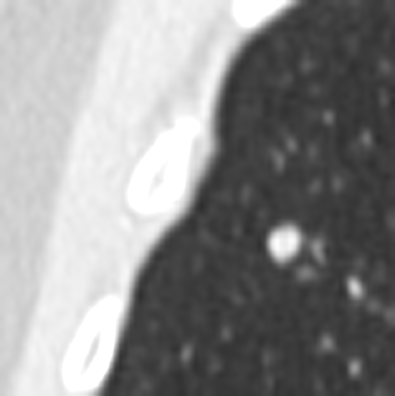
CT of the lungs, targeted coronal reconstruction, lung window (level -550, width 1400 HU).
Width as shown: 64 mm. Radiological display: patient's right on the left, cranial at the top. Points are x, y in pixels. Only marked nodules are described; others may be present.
- Findings: This plane shows a nodule of about 0.8 x 0.6 cm in the lung.
- Position: (283, 244).
- Impression: Nodule in the lung, 0.8 cm.